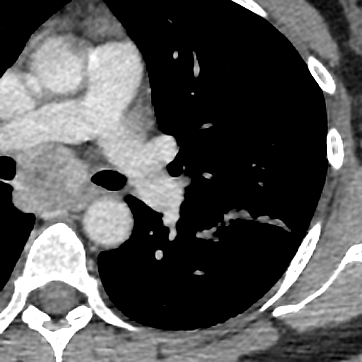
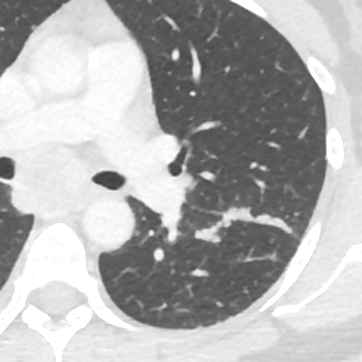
CT of the lungs, enlarged axial slice, shown in a soft-tissue window and a lung window.
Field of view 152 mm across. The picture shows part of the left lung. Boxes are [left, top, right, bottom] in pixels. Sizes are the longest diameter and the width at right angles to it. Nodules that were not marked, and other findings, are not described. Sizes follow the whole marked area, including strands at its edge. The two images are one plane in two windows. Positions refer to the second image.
An irregular mass or group of merging nodules is seen in the left lung, subpleural; it measures about 40 x 15 mm on this slice. It is of uniform soft-tissue density and hides the vessels within it. Its bounding box is [195, 207, 291, 244].